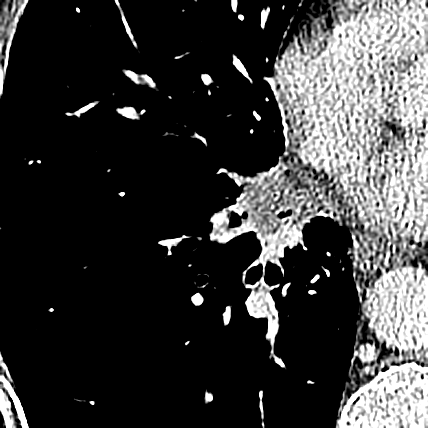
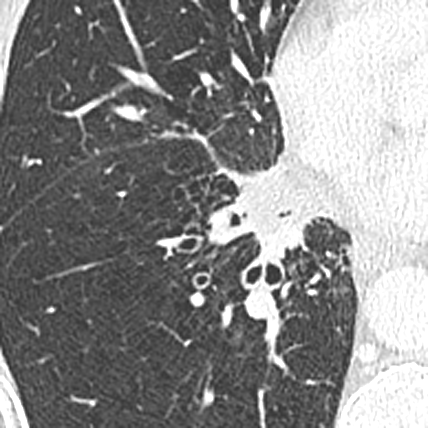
CT of the lungs, enlarged transverse slice, mediastinal window, then lung window.
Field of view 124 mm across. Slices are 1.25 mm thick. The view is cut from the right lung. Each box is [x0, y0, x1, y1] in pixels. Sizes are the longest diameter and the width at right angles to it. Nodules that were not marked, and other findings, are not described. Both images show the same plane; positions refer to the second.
Solid mass in the right lung, about 32 x 31 mm. It is of soft-tissue attenuation, about 70 HU. Its bounding box is [234, 157, 339, 266].